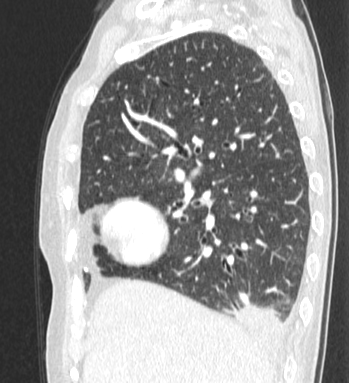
CT of the lungs with intravenous contrast, sagittal reformatted image, lung window.
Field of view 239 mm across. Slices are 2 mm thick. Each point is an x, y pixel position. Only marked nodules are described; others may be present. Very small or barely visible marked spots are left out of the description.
- Findings: This plane shows a nodule of about 4 mm in the mid zone, posterior.
- Position: (277, 155).